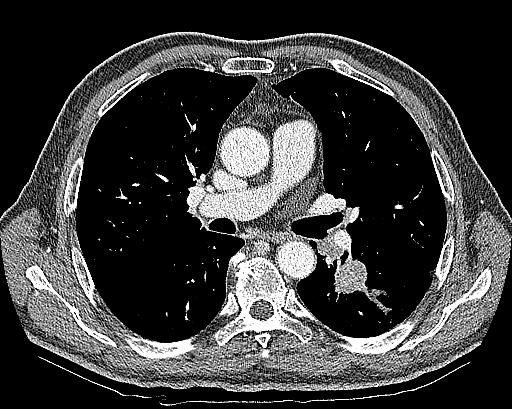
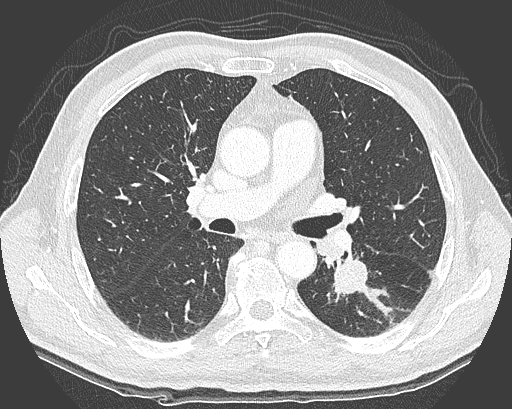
CT of the lungs, axial image, shown in a soft-tissue window and a lung window.
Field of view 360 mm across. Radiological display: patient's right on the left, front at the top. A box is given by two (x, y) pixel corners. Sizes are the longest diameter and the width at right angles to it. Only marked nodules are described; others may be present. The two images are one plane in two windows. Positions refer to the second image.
Solid nodule in the mid zone of the left lung, posteriorly, about 2.8 x 2.4 cm. It is dense throughout, with no ground-glass part. It is of soft-tissue attenuation, about 80 HU. It lies within (334, 259)-(367, 294).